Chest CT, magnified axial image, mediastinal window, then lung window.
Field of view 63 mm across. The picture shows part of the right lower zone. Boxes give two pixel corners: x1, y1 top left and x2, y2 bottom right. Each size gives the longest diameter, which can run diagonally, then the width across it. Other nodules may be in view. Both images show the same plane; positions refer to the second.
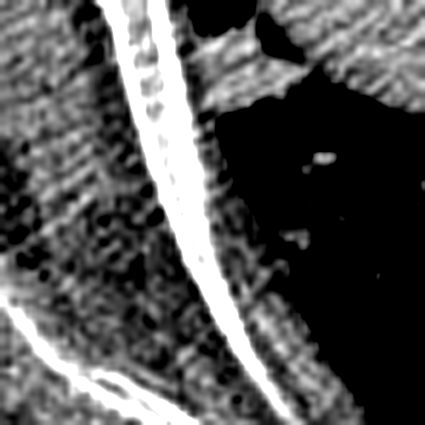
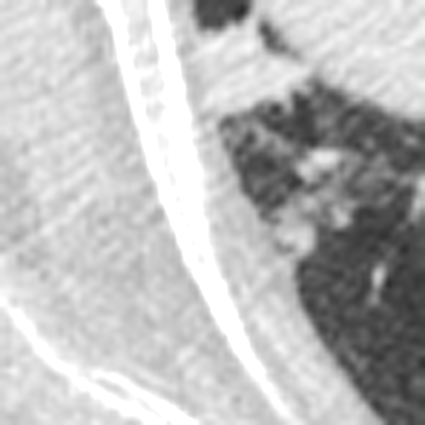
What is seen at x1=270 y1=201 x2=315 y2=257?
Round pulmonary nodule in the right lower zone, in contact with the chest wall pleura, about 8 mm.
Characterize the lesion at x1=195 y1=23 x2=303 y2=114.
Solid pulmonary nodule in the right lung, against the costal pleura, about 17 x 15 mm. It is dense throughout, with no ground-glass part. On the soft-tissue window it remains visible, about 80 HU.